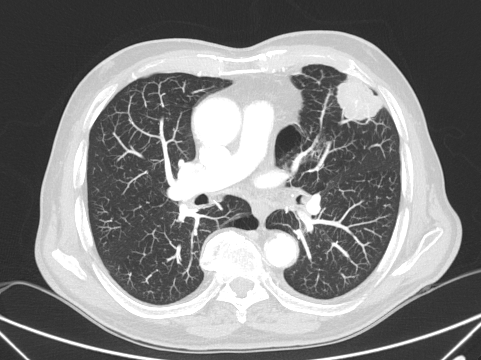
CT of the lungs, contrast-enhanced, 10 mm axial MIP, lung window (level -500, width 1500 HU).
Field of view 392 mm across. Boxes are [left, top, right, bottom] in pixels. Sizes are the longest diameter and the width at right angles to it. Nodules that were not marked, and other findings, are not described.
Description: There is a solid lung mass in the left lung, anteriorly, measuring about 42 x 37 mm. Position: [337, 72, 384, 122].
Conclusion: 42 mm solid lung mass in the left lung.